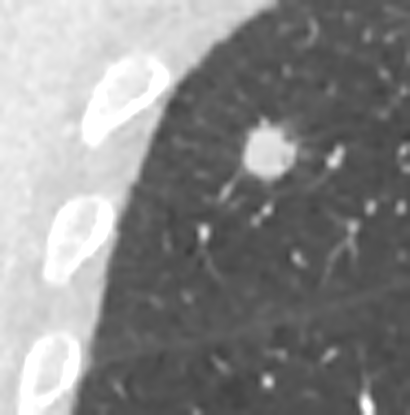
CT of the chest, targeted coronal reconstruction, lung window (level -600, width 1600 HU).
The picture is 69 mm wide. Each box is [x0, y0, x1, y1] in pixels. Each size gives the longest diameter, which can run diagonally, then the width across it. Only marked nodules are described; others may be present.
{"findings": "There is a solid nodule in the lung, measuring about 8 mm.", "position": "It lies within [248, 130, 293, 177]."}